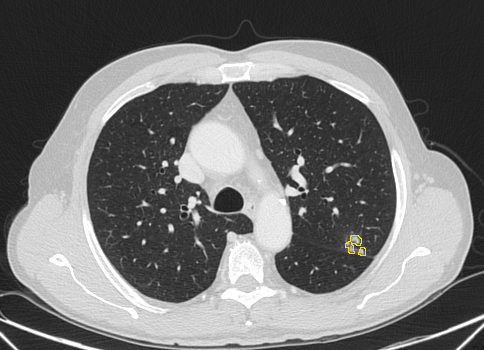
CT of the lungs, axial image, lung window (level -450, width 1500 HU).
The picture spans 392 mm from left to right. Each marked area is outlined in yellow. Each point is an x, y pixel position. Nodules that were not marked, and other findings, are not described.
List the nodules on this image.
This slice shows at least two nodules. (1) Irregular nodule or cluster of touching nodules, 1.5 x 1.0 cm, in the left lung, posteriorly, at (354, 239). (2) 0.5 x 0.5 cm nodule in the upper zone of the left lung, posterior, subpleural, at (362, 251).